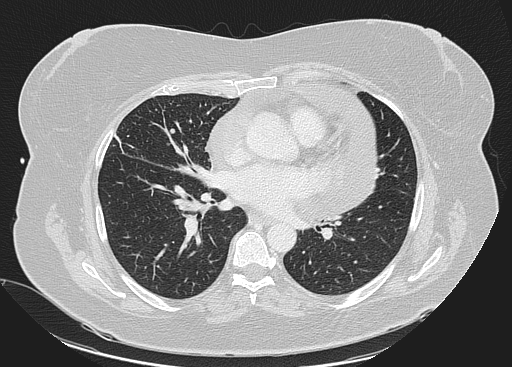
CT of the chest, contrast-enhanced, axial slice, lung window (level -450, width 1500 HU).
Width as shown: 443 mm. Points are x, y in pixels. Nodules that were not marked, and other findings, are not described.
FINDINGS: Two nodules are seen on this slice. (1) Nodule, 3 mm, in the right lung, anterior, at (168, 144). (2) 6 by 4 mm nodule in the right lung, anterior, surrounded by aerated lung, at (173, 132).
Conclusion: Multiple pulmonary nodules in the right lung, up to 6 mm here.